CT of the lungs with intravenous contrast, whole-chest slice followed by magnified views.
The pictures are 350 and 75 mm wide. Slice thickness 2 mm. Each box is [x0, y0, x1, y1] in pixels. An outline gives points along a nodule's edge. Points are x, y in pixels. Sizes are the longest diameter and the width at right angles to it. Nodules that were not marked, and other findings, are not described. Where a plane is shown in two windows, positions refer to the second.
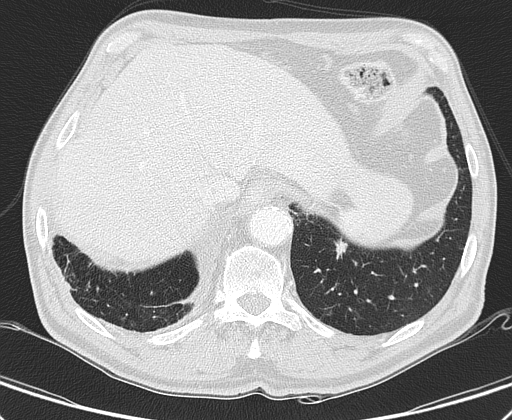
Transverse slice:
There is a solid lung nodule in the left lower lobe, measuring about 16 by 10 mm. It lies within [335, 237, 348, 260].
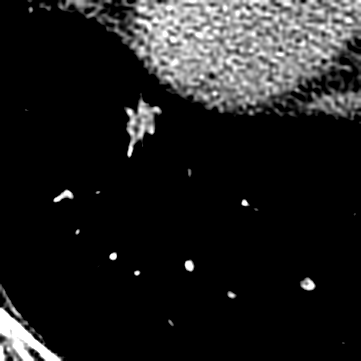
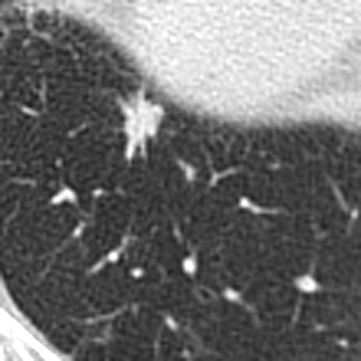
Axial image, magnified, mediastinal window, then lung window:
A solid lung nodule is seen in the left lower lobe; it measures about 16 by 10 mm on this slice. Outline: 143,87 121,105 126,163 132,163 138,152 146,159 166,116.
Impression: Solid lung nodule in the left lower lobe, up to 16 mm on these images.